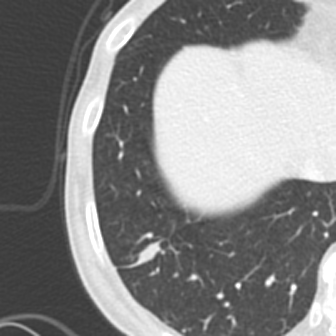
Chest CT, transverse slice, magnified, lung window (level -600, width 1600 HU).
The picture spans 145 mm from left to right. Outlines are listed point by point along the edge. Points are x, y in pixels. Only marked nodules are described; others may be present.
Solid nodule in the lung, about 1.2 x 0.4 cm. Its outline runs through 157,244 151,245 144,251 137,263 151,257 158,249.